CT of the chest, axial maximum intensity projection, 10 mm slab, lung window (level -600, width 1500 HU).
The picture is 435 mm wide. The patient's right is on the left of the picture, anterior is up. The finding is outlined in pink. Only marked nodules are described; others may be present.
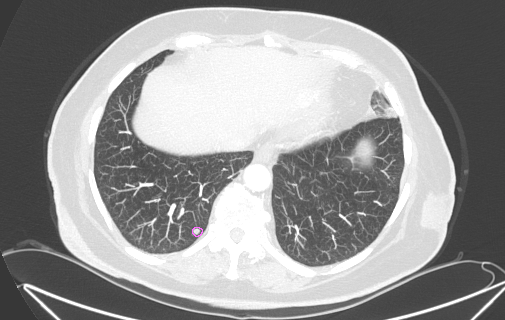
This projection shows a nodule of about 7 mm in the right lower lobe, posteriorly.